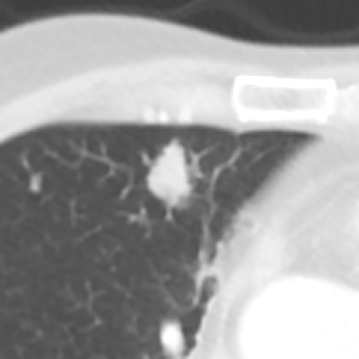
CT of the lungs, targeted transverse slice, lung window settings.
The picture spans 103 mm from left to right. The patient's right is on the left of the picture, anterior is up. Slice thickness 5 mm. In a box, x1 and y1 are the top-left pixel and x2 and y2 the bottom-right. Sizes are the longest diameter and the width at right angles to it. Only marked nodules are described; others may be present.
This slice shows a solid nodule of about 1.9 x 1.3 cm in the lung, close to the pleura. It lies within x1=151 y1=142 x2=192 y2=207.